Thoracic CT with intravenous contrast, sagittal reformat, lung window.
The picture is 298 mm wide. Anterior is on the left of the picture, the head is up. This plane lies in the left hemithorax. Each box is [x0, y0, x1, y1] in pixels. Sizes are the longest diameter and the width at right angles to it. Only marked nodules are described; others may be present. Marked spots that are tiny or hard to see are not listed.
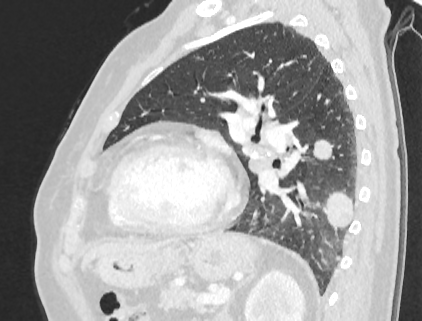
Findings: At least two nodules are seen on this plane. (1) Nodule, 15 by 15 mm, in the left mid zone, posterior, within [314, 140, 332, 159]. (2) Solid nodule, 26 by 20 mm, in the left basal zone, posterior, within [327, 192, 354, 226].
Conclusion: Multiple pulmonary nodules, up to 26 mm here.